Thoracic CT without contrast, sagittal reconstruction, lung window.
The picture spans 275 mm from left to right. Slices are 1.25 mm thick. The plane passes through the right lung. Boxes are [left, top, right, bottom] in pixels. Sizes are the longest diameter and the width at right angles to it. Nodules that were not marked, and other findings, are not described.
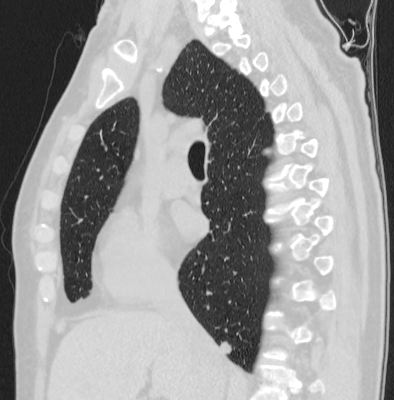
Description: Oval solid nodule in the right lower lung, about 10 by 7 mm. It is dense throughout, with no ground-glass part. Position: [221, 341, 232, 353].
IMPRESSION: 10 mm solid nodule in the lower zone of the right lung.